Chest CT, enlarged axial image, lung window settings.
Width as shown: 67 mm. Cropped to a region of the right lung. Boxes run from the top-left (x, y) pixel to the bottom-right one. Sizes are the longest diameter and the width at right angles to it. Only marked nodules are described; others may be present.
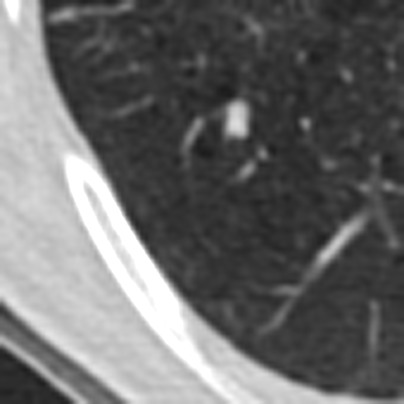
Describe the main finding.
Lung nodule in the right lung, about 7 x 5 mm.
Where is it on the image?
Position: (224, 102) to (251, 142).